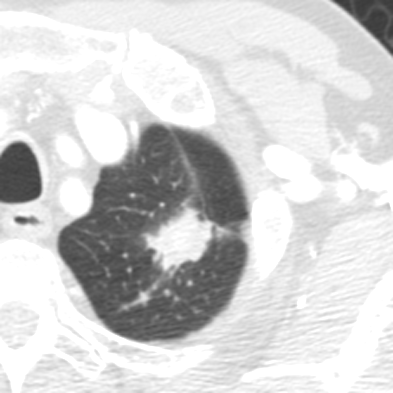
Thoracic CT, enlarged transverse slice, lung window.
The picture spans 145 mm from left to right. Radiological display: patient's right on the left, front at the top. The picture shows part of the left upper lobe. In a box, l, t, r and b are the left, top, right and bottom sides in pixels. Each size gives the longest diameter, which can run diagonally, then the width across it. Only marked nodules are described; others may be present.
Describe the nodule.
This slice shows a solid lung mass of about 28 x 25 mm in the left upper lobe.
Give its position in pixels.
Its bounding box is l=139, t=204, r=214, b=277.